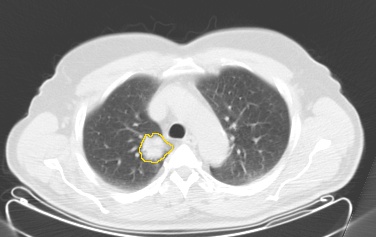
CT of the chest, axial image, lung window.
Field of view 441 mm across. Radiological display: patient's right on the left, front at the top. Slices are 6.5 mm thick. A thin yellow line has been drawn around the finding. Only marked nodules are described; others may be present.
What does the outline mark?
Solid mass in the right upper lung, abutting the mediastinal or hilar structures, about 3.7 x 3.2 cm.
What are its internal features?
It is of uniform soft-tissue density and hides the vessels within it.